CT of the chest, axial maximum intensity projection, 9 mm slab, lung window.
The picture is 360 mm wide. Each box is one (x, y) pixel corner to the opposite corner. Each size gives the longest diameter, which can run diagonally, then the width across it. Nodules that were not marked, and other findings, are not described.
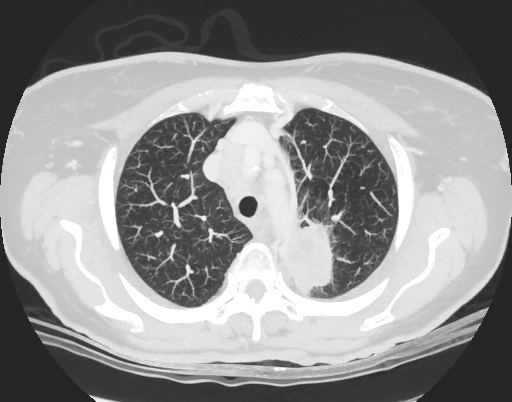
This projection shows a solid mass of about 56 x 37 mm in the left upper zone, posterior. Its bounding box is (281, 215) to (332, 293).